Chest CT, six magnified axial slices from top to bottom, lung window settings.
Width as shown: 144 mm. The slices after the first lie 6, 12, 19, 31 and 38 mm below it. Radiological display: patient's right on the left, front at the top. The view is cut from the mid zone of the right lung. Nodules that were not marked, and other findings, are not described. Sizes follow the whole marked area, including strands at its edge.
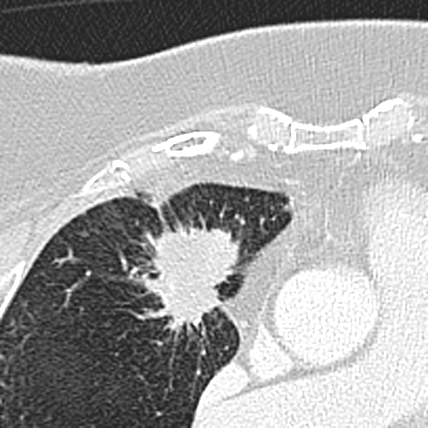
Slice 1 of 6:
This slice shows a solid mass of about 3.7 x 2.9 cm in the right mid zone.
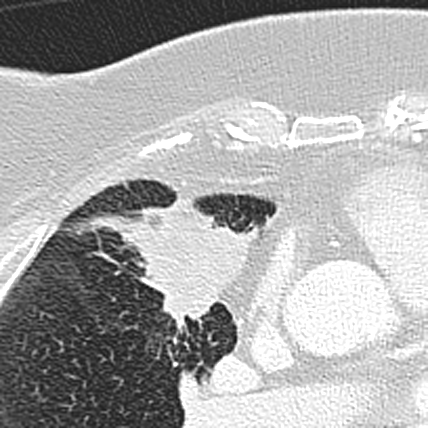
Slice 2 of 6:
Solid mass in the mid zone of the right lung, against the mediastinum or hilum, about 5.6 x 4.1 cm. It is dense throughout, with no ground-glass part.
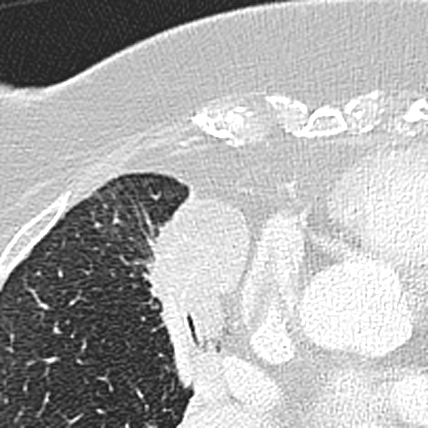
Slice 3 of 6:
This slice shows a solid mass of about 4.7 x 3.2 cm in the mid zone of the right lung, against the mediastinum or hilum.
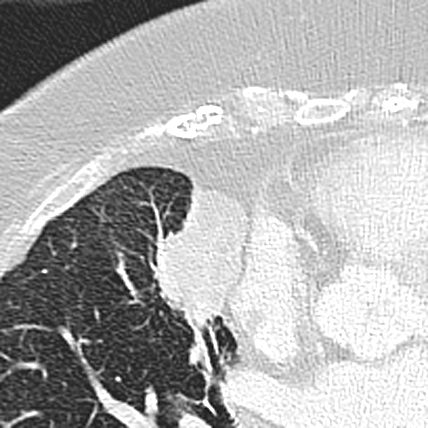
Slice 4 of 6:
This slice shows a solid mass of about 4.6 x 2.8 cm in the mid zone of the right lung, abutting the mediastinal or hilar structures.
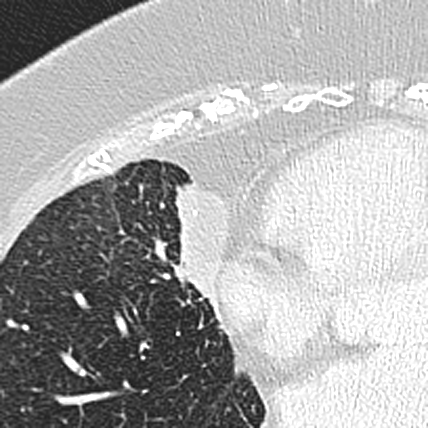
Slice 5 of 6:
A solid mass is seen in the mid zone of the right lung; it measures about 4.2 x 2.0 cm on this slice.
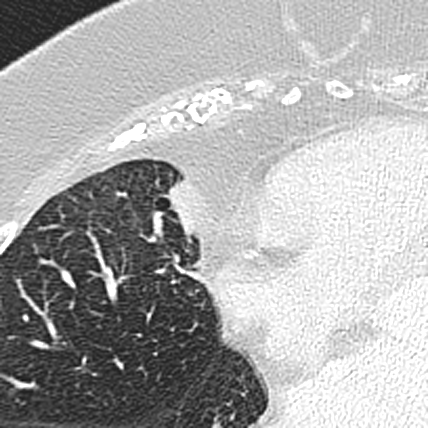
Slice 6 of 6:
Solid mass in the right mid zone, about 2.5 x 1.3 cm.
IMPRESSION: Solid mass in the mid zone of the right lung, up to 5.6 cm on these images.